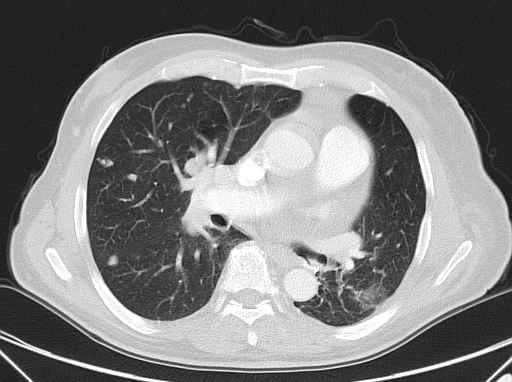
Chest CT, series of six axial images, cranial to caudal, lung window settings.
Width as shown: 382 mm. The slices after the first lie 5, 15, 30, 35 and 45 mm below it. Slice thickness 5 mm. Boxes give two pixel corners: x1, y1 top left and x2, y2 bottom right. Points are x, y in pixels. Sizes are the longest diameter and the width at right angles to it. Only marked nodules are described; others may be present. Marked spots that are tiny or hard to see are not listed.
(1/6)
This slice shows four pulmonary nodules. (1) 10 x 8 mm nodule in the right lung, close to the pleura, within x1=100 y1=157 x2=113 y2=167. (2) 9 x 7 mm nodule in the right lung, posterior, peripheral, within x1=108 y1=255 x2=116 y2=265. (3) Nodule, 8 x 6 mm, in the right lung, away from the chest wall, within x1=127 y1=174 x2=137 y2=181. (4) Solid nodule, 20 x 13 mm, in the right lung, within x1=184 y1=153 x2=205 y2=176.
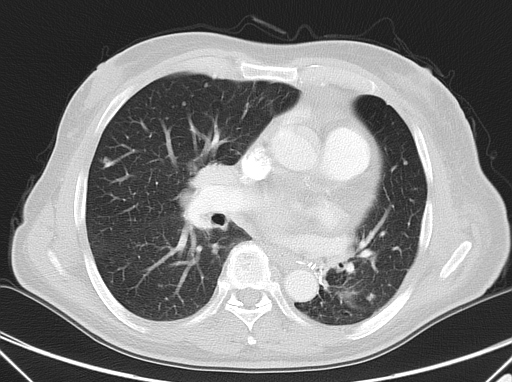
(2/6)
This slice shows at least six nodules. (1) 6 x 4 mm nodule in the right lung, at (105, 160). (2) Nodule, 4 mm, in the right lung, anteriorly, away from the chest wall, at (184, 103). (3) 5 mm nodule in the right lung, anteriorly, subpleural, at (206, 84). (4) 5 mm nodule in the right lung, within x1=213 y1=248 x2=219 y2=253. (5) 8 x 5 mm nodule in the mid zone of the left lung, posteriorly, close to the pleura, within x1=366 y1=293 x2=376 y2=300. (6) 4 mm nodule in the left mid zone, peripheral, at (405, 162).
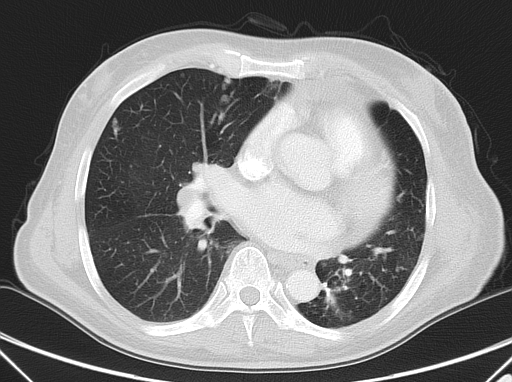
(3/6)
At least five nodules are seen on this slice. (1) Cluster of touching nodules or irregular nodule, 13 x 5 mm, in the right lung, anteriorly, within x1=112 y1=118 x2=118 y2=135. (2) 4 mm nodule in the right lung, anterior, subpleural, at (182, 75). (3) Nodule, 6 mm, in the right lung, anterior, surrounded by aerated lung, within x1=219 y1=112 x2=225 y2=119. (4) Nodule, 6 mm, in the right lung, anterior, within x1=220 y1=95 x2=227 y2=103. (5) Cluster of touching nodules or irregular nodule, 11 x 6 mm, in the right lung, anterior, within x1=221 y1=77 x2=230 y2=90.
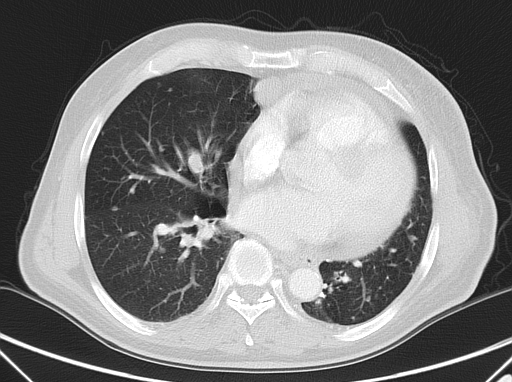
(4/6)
This slice shows six pulmonary nodules. (1) Nodule, 6 mm, in the right lung, away from the chest wall, within x1=111 y1=206 x2=118 y2=211. (2) Nodule, 6 mm, in the right lung, within x1=158 y1=247 x2=165 y2=253. (3) Solid nodule, 14 x 10 mm, in the right lung, away from the chest wall, within x1=190 y1=155 x2=203 y2=172. (4) 6 mm nodule in the left lower zone, posterior, within x1=327 y1=286 x2=334 y2=292. (5) Nodule, 6 x 4 mm, in the left lower zone, posterior, within x1=365 y1=295 x2=371 y2=302. (6) 6 x 4 mm nodule in the left lower lung, peripheral, within x1=410 y1=236 x2=417 y2=240.
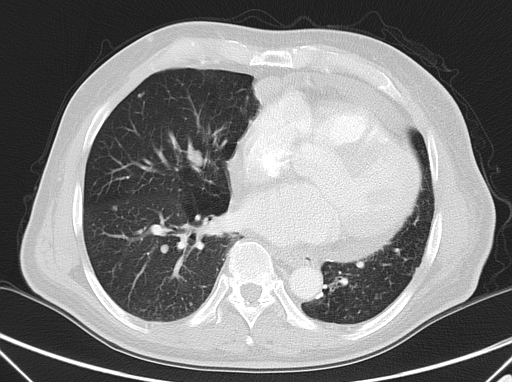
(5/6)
There are four pulmonary nodules on this slice. (1) Nodule, 4 mm, in the right lung, at (115, 207). (2) 4 mm nodule in the right lung, anteriorly, peripheral, at (140, 94). (3) 7 mm nodule in the right lung, surrounded by aerated lung, within x1=161 y1=244 x2=168 y2=252. (4) Solid nodule, 14 x 10 mm, in the right lung, away from the chest wall, within x1=189 y1=150 x2=202 y2=166.
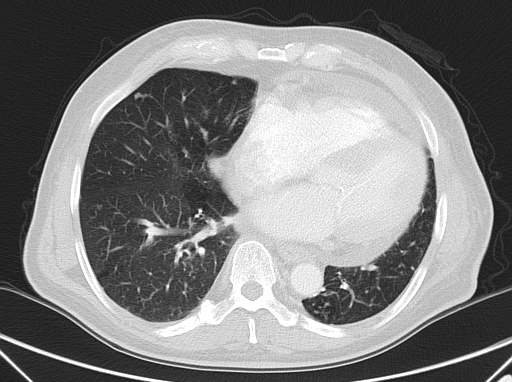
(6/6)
Three nodules are seen on this slice. (1) 4 mm nodule in the right lung, at (99, 207). (2) Nodule, 6 mm, in the right lung, anterior, within x1=134 y1=92 x2=141 y2=98. (3) Nodule, 4 mm, in the right lung, anteriorly, close to the pleura, at (233, 82).
Conclusion: These slices show multiple nodules in both lungs.